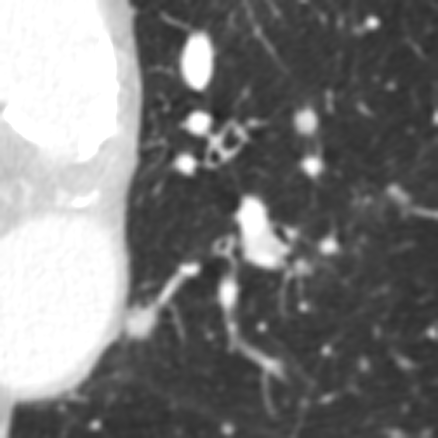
Thoracic CT, magnified axial slice, lung window (level -450, width 1500 HU).
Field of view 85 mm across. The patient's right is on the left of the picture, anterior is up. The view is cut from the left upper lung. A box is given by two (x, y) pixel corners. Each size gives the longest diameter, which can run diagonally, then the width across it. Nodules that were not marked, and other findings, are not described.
FINDINGS: This slice shows two pulmonary nodules. (1) 8 by 6 mm solid lung nodule in the left upper zone, within (129, 302)-(159, 343). (2) Lung nodule, 6 mm, in the left lung, surrounded by aerated lung, within (299, 108)-(319, 138).
Conclusion: Multiple pulmonary nodules, up to 8 mm here.